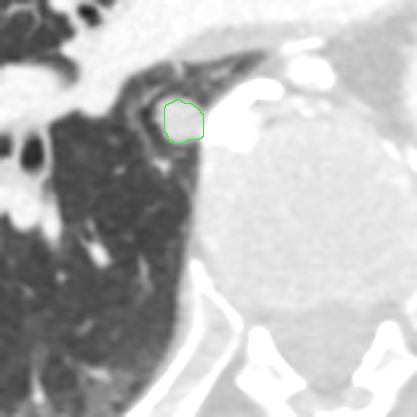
CT of the lungs, axial image, magnified, lung window (level -500, width 1500 HU).
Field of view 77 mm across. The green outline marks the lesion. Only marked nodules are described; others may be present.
- Findings: There is a solid nodule in the lung, measuring about 8 mm.
- Impression: Solid nodule in the lung, 8 mm.